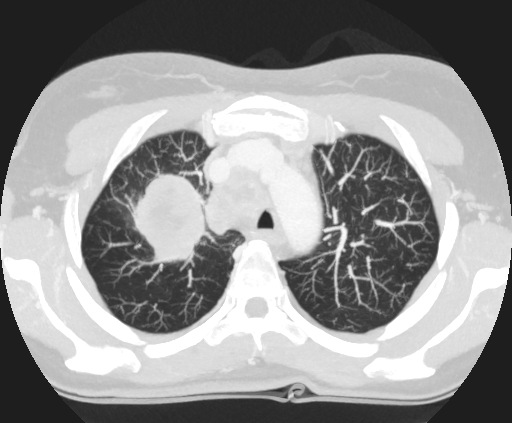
CT of the lungs, 12 mm axial MIP, lung window settings.
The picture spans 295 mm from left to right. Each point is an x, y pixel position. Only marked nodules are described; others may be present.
Description: There is a solid lung mass in the right upper lobe, measuring about 54 by 43 mm. It lies at (171, 217).
Conclusion: Right upper lobe: solid lung mass, 54 mm.